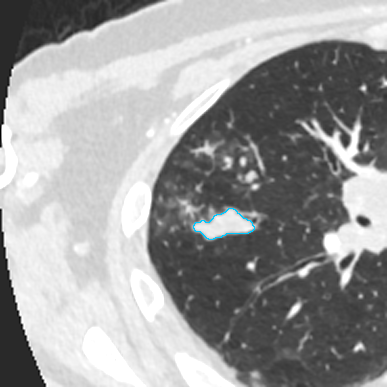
CT of the lungs, enlarged transverse slice, lung window (level -550, width 1400 HU).
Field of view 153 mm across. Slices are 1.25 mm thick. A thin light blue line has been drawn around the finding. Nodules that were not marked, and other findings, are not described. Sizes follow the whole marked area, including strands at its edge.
Solid nodule in the lung, away from the chest wall, about 2.3 x 1.1 cm.